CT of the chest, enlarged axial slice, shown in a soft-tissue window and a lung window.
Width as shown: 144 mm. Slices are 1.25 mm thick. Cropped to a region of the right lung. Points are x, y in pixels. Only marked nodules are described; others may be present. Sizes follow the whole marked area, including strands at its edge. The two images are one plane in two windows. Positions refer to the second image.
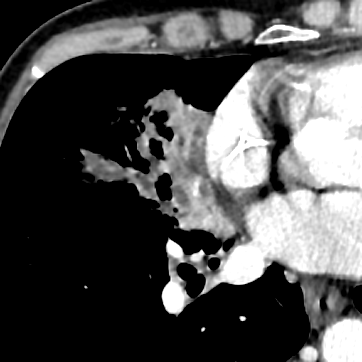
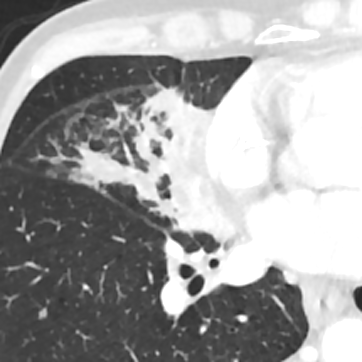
On this image: At least two lesions are seen on this slice. (1) 0.6 x 0.4 cm pulmonary nodule in the right lung, away from the chest wall, at (43, 314). (2) Irregular mass or group of merging nodules, 7.1 x 5.1 cm, in the right lung, at (177, 181).
Summary: Multiple pulmonary lesions, up to 7.1 cm here.